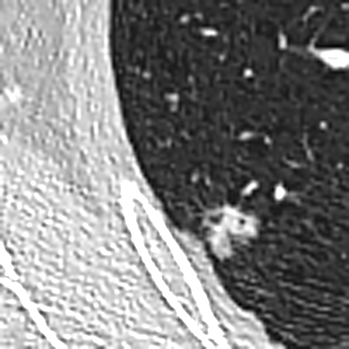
CT of the chest, series of four enlarged axial images, cranial to caudal, lung window (level -450, width 1500 HU).
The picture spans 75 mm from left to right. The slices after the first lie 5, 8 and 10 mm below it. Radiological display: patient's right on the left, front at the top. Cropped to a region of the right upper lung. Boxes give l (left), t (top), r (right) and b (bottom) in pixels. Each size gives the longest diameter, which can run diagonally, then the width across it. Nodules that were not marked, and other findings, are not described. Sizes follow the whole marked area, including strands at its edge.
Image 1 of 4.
There is a nodule in the upper zone of the right lung, measuring about 12 by 11 mm. It lies within l=206, t=209, r=254, b=264.
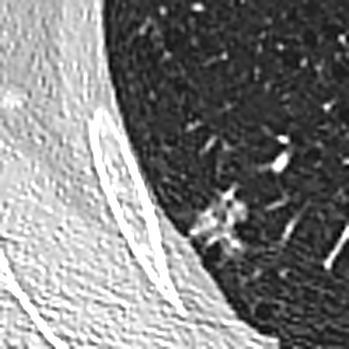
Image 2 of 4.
A lobulated or irregular nodule is seen in the upper zone of the right lung; it measures about 16 by 12 mm on this slice. Location on the image: l=187, t=185, r=254, b=257.
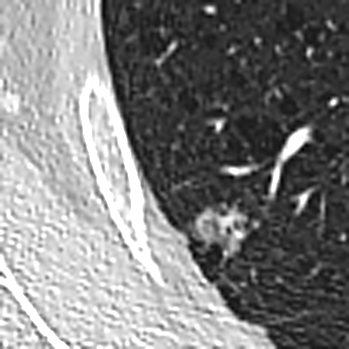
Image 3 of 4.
A nodule is seen in the right upper lung; it measures about 13 by 13 mm on this slice. Its bounding box is l=195, t=209, r=252, b=261.
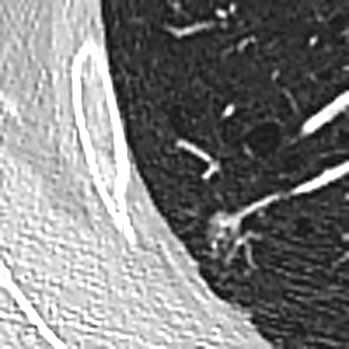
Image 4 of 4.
This slice shows a nodule of about 10 by 5 mm in the right upper zone. It is larger on the slices above. Location on the image: l=206, t=213, r=236, b=254.
Conclusion: Nodule in the right upper zone, up to 16 mm on these images.